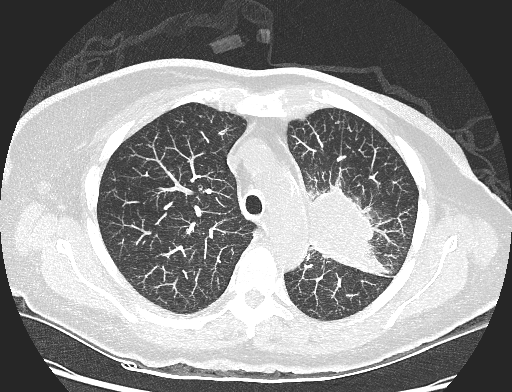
Chest CT, axial maximum intensity projection, 10 mm slab, lung window (level -500, width 1500 HU).
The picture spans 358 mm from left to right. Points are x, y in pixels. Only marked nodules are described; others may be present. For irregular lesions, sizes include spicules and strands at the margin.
Irregular solid mass in the left upper lobe, about 78 x 48 mm. Location on the image: (339, 229).